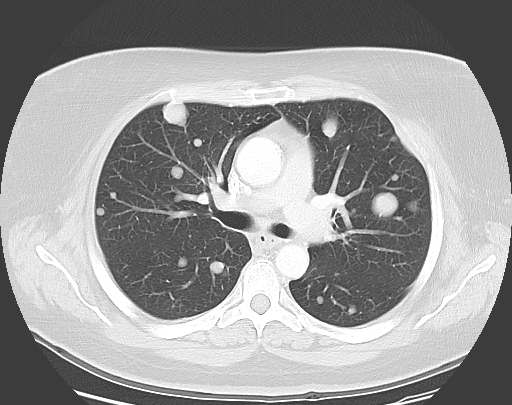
Thoracic CT, transverse slice, lung window settings.
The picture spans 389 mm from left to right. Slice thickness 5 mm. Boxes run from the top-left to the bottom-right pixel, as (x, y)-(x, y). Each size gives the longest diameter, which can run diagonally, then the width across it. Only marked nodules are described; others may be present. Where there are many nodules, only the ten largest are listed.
Description: This slice shows many nodules. (1) Nodule, 7 mm, in the right lung, within (97, 208)-(104, 215). (2) Nodule, 20 by 17 mm, in the right mid lung, anterior, in contact with the chest wall pleura, within (164, 104)-(189, 126). (3) 10 by 9 mm nodule in the right mid lung, away from the chest wall, within (172, 167)-(182, 179). (4) Nodule, 8 mm, in the right lung, posteriorly, within (179, 258)-(188, 266). (5) Nodule, 8 mm, in the right lung, anterior, away from the chest wall, within (194, 138)-(203, 147). (6) Nodule, 13 by 10 mm, in the mid zone of the right lung, posteriorly, within (208, 260)-(224, 273). (7) 13 by 13 mm nodule in the mid zone of the left lung, anterior, within (322, 121)-(336, 136). (8) Nodule, 22 by 19 mm, in the mid zone of the left lung, away from the chest wall, within (370, 192)-(397, 216). (9) 6 mm nodule in the left lung, anterior, within (390, 136)-(396, 142). (10) Nodule, 8 mm, in the left mid lung, within (407, 200)-(417, 210).
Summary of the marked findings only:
Multiple pulmonary nodules in both lungs, up to 22 mm here.